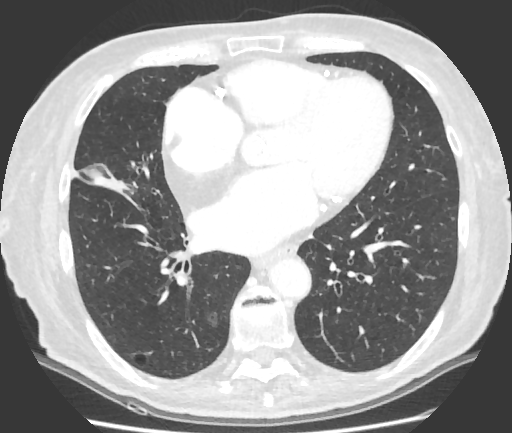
CT of the chest, contrast-enhanced, axial image, lung window (level -600, width 1500 HU).
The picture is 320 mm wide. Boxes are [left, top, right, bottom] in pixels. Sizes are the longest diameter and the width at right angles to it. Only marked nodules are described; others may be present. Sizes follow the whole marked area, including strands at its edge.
FINDINGS: A solid mass is seen in the right lung; it measures about 22 x 8 mm on this slice. Its bounding box is [94, 175, 127, 192].